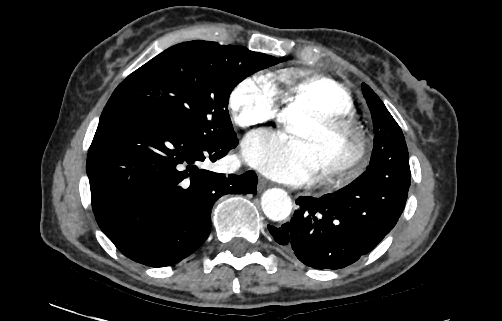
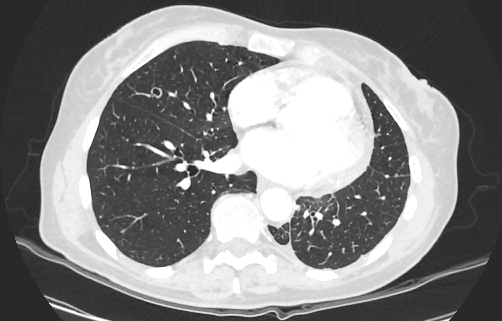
CT of the chest, axial image, shown in a soft-tissue window and a lung window.
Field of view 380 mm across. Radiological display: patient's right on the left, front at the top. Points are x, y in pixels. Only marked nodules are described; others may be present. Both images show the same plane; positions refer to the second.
Description: There are two pulmonary nodules on this slice. (1) Nodule, 3 mm, in the right lower zone, posteriorly, peripheral, at (100, 217). (2) 10 x 8 mm air-containing cystic lesion in the right lung, anteriorly, away from the chest wall, at (156, 91).
IMPRESSION: Two pulmonary nodules in the right lung, the largest 10 mm on this slice.